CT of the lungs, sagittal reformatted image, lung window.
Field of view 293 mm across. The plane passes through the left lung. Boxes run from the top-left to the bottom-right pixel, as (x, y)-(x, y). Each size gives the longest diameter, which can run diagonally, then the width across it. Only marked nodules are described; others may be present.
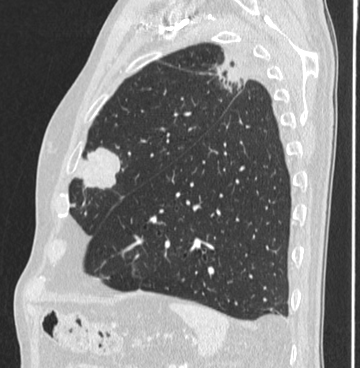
FINDINGS: A solid mass is seen in the left lung, anteriorly; it measures about 3.8 x 3.2 cm on this plane. It is dense throughout, with no ground-glass part. Its bounding box is (74, 148)-(119, 187).
Impression: Solid mass in the left lung, 3.8 cm.